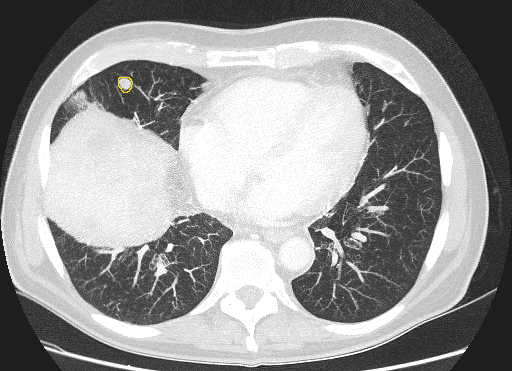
Thoracic CT, axial maximum intensity projection, 9 mm slab, lung window (level -450, width 1500 HU).
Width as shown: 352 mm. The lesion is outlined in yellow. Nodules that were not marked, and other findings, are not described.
Solid nodule in the lower zone of the right lung, anterior, about 10 x 9 mm.